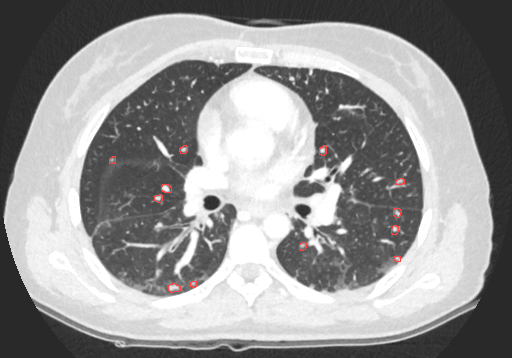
Thoracic CT, axial slice, lung window settings.
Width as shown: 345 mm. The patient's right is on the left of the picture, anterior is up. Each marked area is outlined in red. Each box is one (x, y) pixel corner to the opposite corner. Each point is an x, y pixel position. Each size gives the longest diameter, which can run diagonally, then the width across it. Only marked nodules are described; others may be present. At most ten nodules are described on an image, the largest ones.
Description: There are 12 pulmonary nodules on this slice. (1) Nodule, 4 mm, in the mid zone of the right lung, away from the chest wall, at (112, 160). (2) Nodule, 5 mm, in the right mid zone, away from the chest wall, within (155, 195) to (161, 201). (3) Nodule, 6 mm, in the mid zone of the right lung, away from the chest wall, within (162, 185) to (170, 191). (4) 7 x 5 mm nodule in the right mid lung, posterior, within (169, 284) to (179, 291). (5) 5 mm nodule in the right mid zone, within (180, 146) to (186, 152). (6) 5 mm nodule in the left mid zone, posteriorly, surrounded by aerated lung, at (303, 245). (7) 6 x 4 mm nodule in the left mid zone, at (323, 150). (8) 5 mm nodule in the mid zone of the left lung, posteriorly, at (394, 230). (9) Nodule, 5 mm, in the left mid zone, within (394, 209) to (400, 216). (10) Nodule, 5 x 3 mm, in the left mid lung, within (396, 179) to (403, 183).
Conclusion: Multiple pulmonary nodules in both lungs, up to 7 mm here.